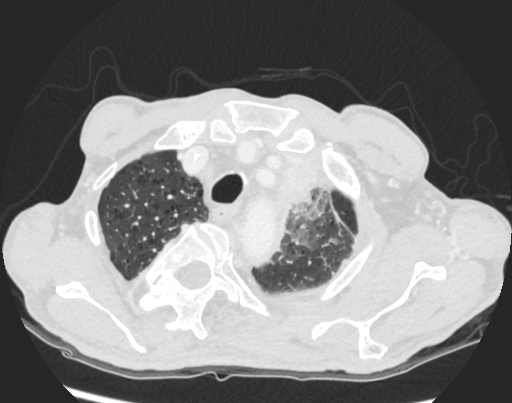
CT of the lungs, transverse slice, lung window (level -500, width 1500 HU).
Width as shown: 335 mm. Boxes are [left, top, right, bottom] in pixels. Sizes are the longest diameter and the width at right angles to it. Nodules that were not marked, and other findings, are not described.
- Findings: This slice shows a solid mass of about 3.2 x 2.1 cm in the left lung, anteriorly. This slice passes near its upper edge.
- Position: It lies within [280, 161, 315, 208].